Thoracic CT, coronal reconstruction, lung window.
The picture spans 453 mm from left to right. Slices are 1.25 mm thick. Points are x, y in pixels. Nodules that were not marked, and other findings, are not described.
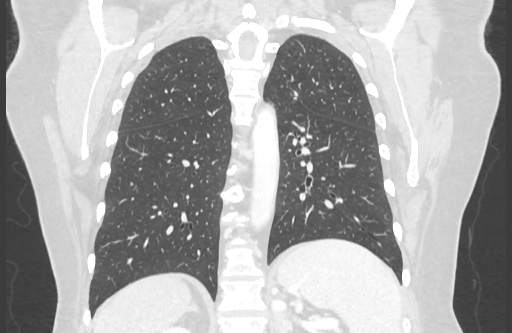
{"findings": "A nodule is seen in the left upper zone; it measures about 0.8 x 0.4 cm on this plane.", "position": "(296, 93).", "impression": "Nodule in the upper zone of the left lung, 0.6 cm in average diameter."}